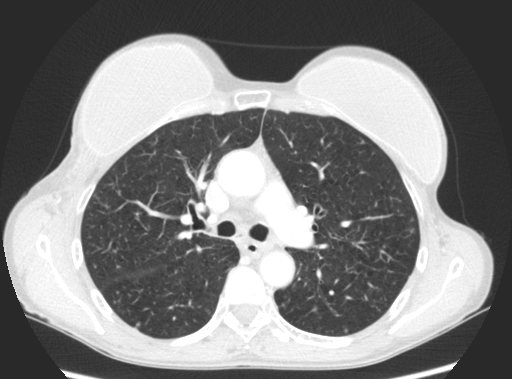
Thoracic CT, contrast-enhanced, transverse slice, lung window (level -550, width 1400 HU).
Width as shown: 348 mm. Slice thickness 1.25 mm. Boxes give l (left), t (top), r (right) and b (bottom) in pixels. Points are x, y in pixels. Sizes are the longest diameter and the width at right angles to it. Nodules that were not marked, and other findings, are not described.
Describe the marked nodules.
This slice shows six pulmonary nodules. (1) 0.3 x 0.2 cm pulmonary nodule in the right mid zone, peripheral, at (95, 266). (2) 0.4 x 0.3 cm pulmonary nodule in the right mid lung, posterior, close to the pleura, at (115, 300). (3) 0.3 x 0.2 cm pulmonary nodule in the right mid zone, posteriorly, subpleural, at (117, 293). (4) Pulmonary nodule, 0.4 x 0.3 cm, in the right mid zone, surrounded by aerated lung, at (118, 267). (5) 0.6 x 0.5 cm pulmonary nodule in the right lung, posteriorly, abutting the pleura, within l=135, t=321, r=142, b=329. (6) 0.3 x 0.3 cm pulmonary nodule in the mid zone of the left lung, posterior, abutting the pleura, at (346, 330).